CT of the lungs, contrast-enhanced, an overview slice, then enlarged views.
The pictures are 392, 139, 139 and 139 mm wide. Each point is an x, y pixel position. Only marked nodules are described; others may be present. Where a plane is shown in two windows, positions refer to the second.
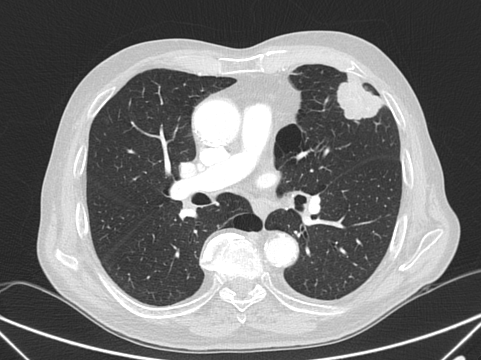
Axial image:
A solid mass is seen in the left lung, anteriorly; it measures about 40 x 34 mm on this slice. Location on the image: (358, 104).
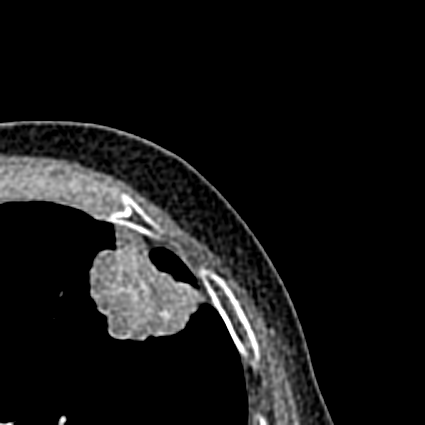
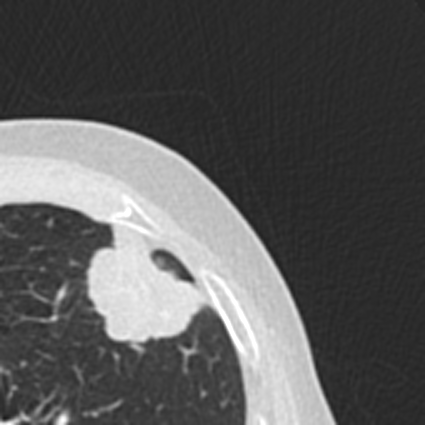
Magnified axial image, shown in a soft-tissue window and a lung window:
It measures about 40 x 34 mm on this slice. On the soft-tissue window it remains visible, about 60 HU.
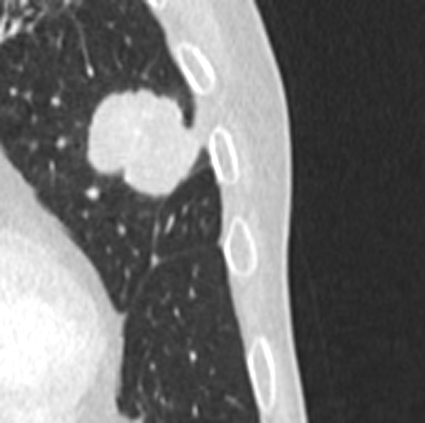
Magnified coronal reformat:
About 37 x 33 mm here.
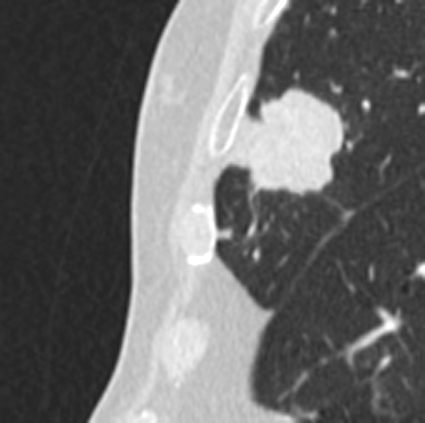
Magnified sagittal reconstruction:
At this level it is about 38 x 32 mm.
Conclusion: Solid mass in the left lung. It has a volume of about 18 mL and a craniocaudal extent of 33 mm.